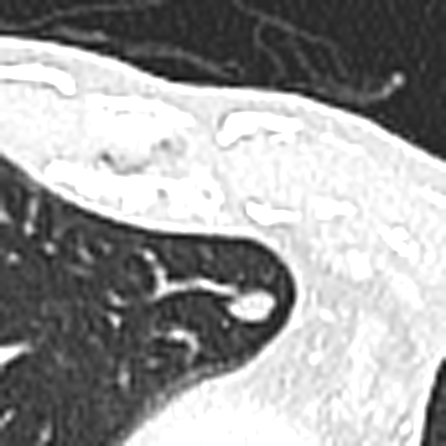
CT of the chest, targeted axial image, lung window settings.
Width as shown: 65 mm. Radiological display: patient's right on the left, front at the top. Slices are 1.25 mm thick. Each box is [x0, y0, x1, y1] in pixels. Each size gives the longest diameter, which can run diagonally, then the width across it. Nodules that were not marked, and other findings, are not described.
- Findings: A solid nodule is seen in the lung; it measures about 0.7 x 0.4 cm on this slice.
- Position: It lies within [230, 297, 274, 326].